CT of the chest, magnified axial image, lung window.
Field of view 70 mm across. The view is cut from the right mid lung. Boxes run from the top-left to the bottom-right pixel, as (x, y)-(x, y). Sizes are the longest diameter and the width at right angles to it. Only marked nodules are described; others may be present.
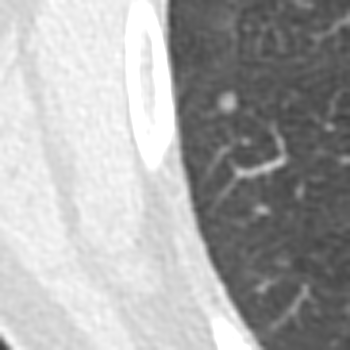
- Findings: Pulmonary nodule in the right mid zone, subpleural, about 5 mm.
- Position: Its bounding box is (219, 92)-(237, 114).